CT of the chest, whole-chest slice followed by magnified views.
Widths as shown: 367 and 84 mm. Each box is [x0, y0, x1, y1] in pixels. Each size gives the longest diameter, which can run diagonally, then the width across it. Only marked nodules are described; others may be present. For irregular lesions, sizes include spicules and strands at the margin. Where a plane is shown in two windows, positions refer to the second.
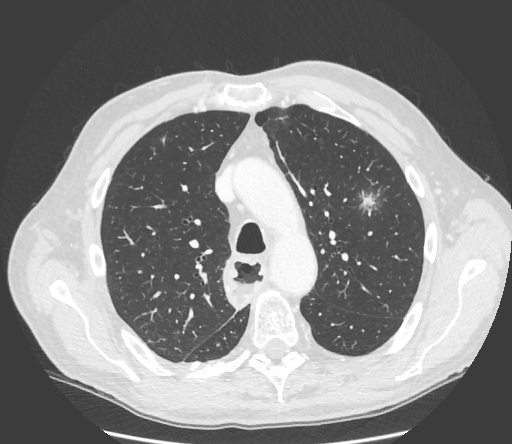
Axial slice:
Cluster of touching nodules or irregular nodule in the upper zone of the left lung, surrounded by aerated lung, about 20 by 13 mm. Position: [359, 190, 376, 217].
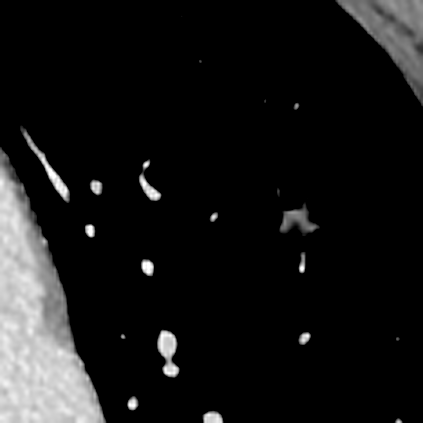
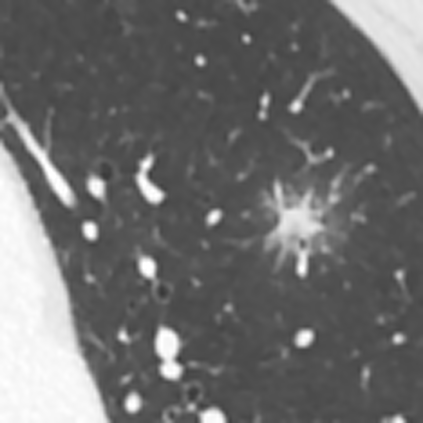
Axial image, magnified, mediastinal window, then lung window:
A cluster of touching nodules or irregular nodule is seen in the upper zone of the left lung, away from the chest wall; it measures about 20 by 13 mm on this slice. It lies within [264, 181, 328, 280].
Summary: Pulmonary nodule in the left upper lung, up to 20 mm on these images.